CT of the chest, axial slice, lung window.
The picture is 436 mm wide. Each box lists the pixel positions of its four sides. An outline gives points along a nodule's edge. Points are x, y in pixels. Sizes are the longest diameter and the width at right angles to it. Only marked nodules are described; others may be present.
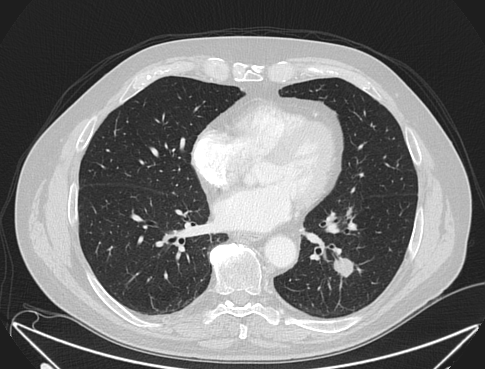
{"findings": "There are two pulmonary nodules on this slice. (1) Solid nodule, 2.1 x 1.8 cm, in the left lower zone, posterior, away from the chest wall, outline (338, 257) (333, 262) (333, 268) (339, 274) (346, 278) (354, 270) (354, 263) (349, 259). (2) Solid nodule, 0.9 x 0.5 cm, in the left lower lung, within left=346, top=208, right=352, bottom=216.", "impression": "Multiple pulmonary nodules in the left lung, up to 2.1 cm here."}